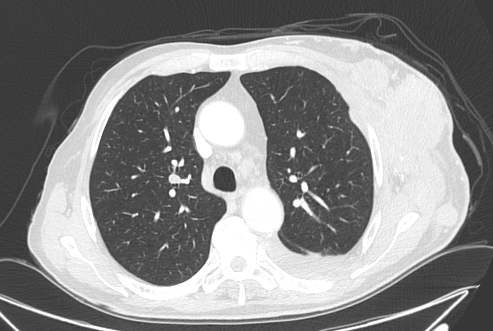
CT of the lungs, an overview slice, then enlarged views.
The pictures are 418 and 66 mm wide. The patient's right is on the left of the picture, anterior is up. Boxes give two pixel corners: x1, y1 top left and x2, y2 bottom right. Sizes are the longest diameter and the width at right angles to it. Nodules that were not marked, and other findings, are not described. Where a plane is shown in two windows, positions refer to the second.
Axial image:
A rounded solid lesion is seen in the upper zone of the right lung, away from the chest wall; it measures about 1.0 x 1.0 cm on this slice. It lies within x1=169 y1=174 x2=180 y2=184.
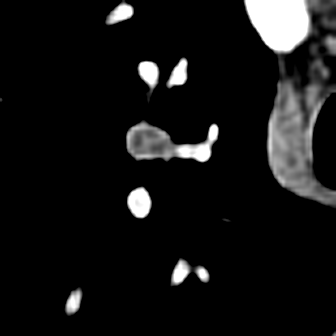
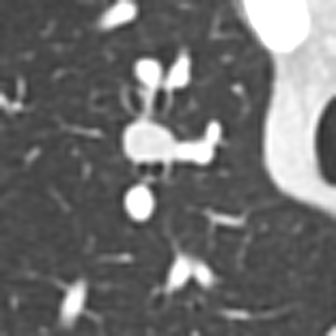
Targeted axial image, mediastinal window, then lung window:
This slice shows a round solid lesion of about 1.0 x 1.0 cm in the lung, away from the chest wall. Its bounding box is x1=125 y1=121 x2=176 y2=167.
Summary: Solid lesion in the right upper zone, up to 1.0 cm on these images.